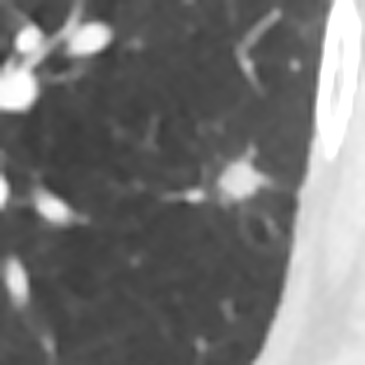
Thoracic CT, enlarged axial image, lung window settings.
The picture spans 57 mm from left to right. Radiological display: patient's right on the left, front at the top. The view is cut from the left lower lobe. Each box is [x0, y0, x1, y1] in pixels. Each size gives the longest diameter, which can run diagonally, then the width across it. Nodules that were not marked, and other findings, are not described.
- Findings: Solid lung nodule in the left lower lobe, about 0.7 x 0.7 cm. This slice passes near its upper edge.
- Position: [220, 156, 266, 200].